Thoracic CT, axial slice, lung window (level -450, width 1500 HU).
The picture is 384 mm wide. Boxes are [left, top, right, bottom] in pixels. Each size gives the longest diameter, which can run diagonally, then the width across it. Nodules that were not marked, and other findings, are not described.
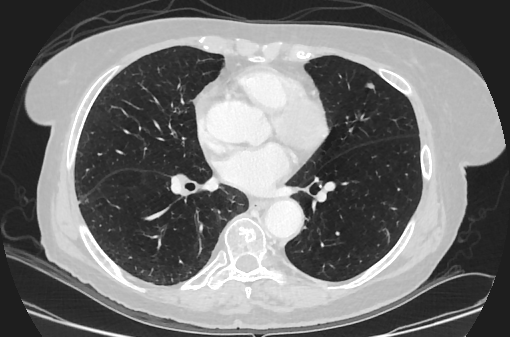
FINDINGS: There is a nodule in the left lung, anterior, subpleural, measuring about 0.7 x 0.4 cm. Position: [367, 83, 374, 89].
Summary: Nodule in the left lung, 0.7 cm.